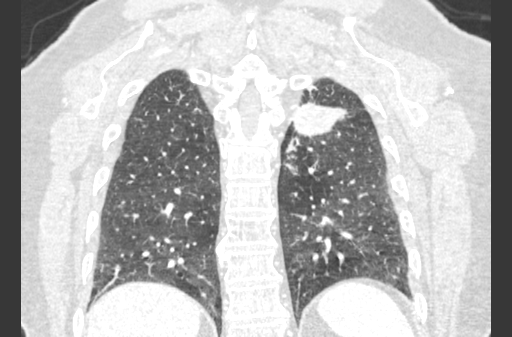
CT of the chest with intravenous contrast, coronal reformat, lung window.
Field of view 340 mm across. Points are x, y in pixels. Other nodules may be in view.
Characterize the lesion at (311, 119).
Solid mass in the left upper zone, about 38 x 22 mm.